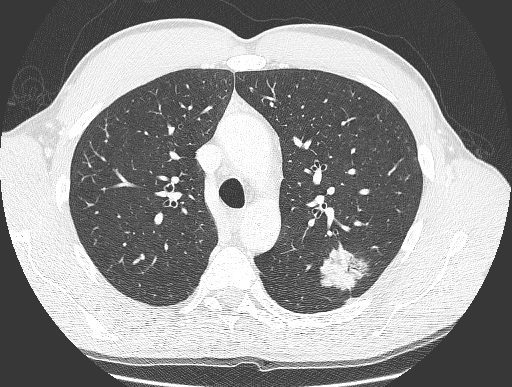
Chest CT, transverse slice through the upper lungs, lung window (level -600, width 1500 HU).
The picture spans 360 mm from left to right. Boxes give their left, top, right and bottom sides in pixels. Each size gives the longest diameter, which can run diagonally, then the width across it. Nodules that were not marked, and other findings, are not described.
On this image: There is a mass in the upper zone of the left lung, posteriorly, measuring about 3.8 x 3.5 cm. Its bounding box is left=318, top=241, right=369, bottom=293.
Impression: Left upper zone: mass, 3.8 cm.